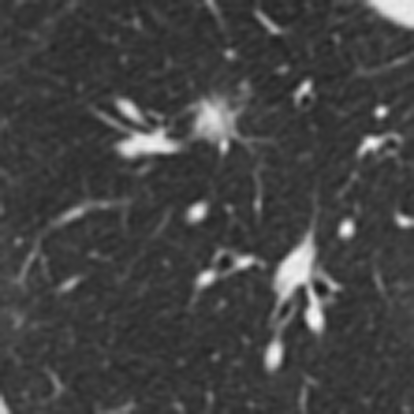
Thoracic CT, series of five enlarged axial images, cranial to caudal, lung window (level -450, width 1500 HU).
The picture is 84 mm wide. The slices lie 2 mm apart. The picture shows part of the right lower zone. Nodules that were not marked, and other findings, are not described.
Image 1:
This slice shows a solid pulmonary nodule of about 11 x 9 mm in the right lower lung.
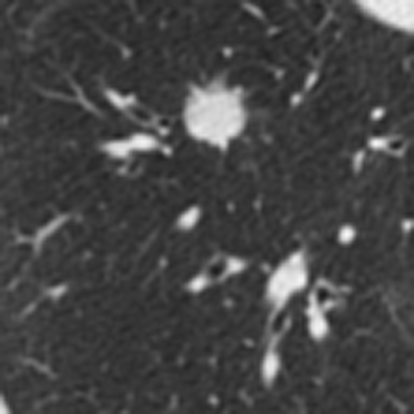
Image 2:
Solid pulmonary nodule in the right lower lung, surrounded by aerated lung, about 14 x 13 mm.
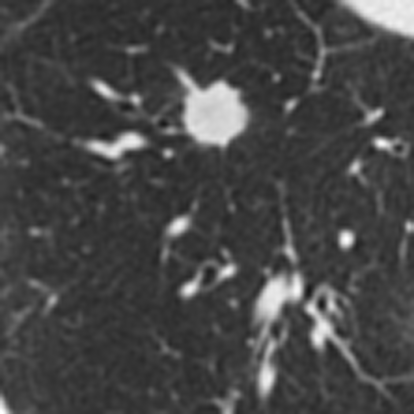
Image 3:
A solid pulmonary nodule is seen in the lower zone of the right lung, surrounded by aerated lung; it measures about 14 x 14 mm on this slice. It is of uniform soft-tissue density and hides the vessels within it.
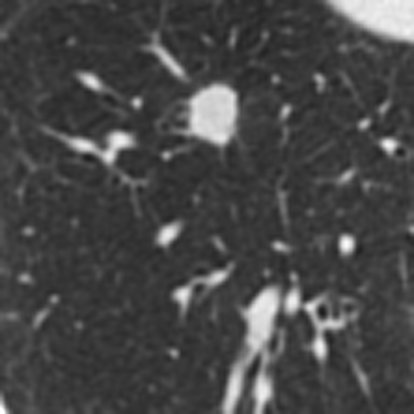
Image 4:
A solid pulmonary nodule is seen in the lower zone of the right lung, away from the chest wall; it measures about 12 x 11 mm on this slice.
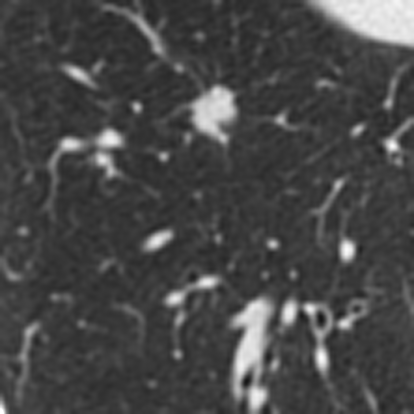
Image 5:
There is a solid pulmonary nodule in the lower zone of the right lung, measuring about 10 x 8 mm. This slice passes near its lower edge.
Impression: Solid pulmonary nodule in the right lower lung. It has a volume of about 1 mL and a craniocaudal extent of 10 mm.